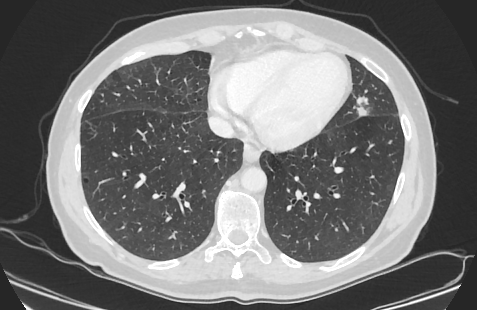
CT of the lungs, contrast-enhanced, axial image through the lower lungs, lung window (level -500, width 1500 HU).
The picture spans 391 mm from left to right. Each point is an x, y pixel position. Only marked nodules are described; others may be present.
Findings: This slice shows a solid nodule of about 7 mm in the left lower lung. This slice passes near its lower edge. It lies at (362, 112).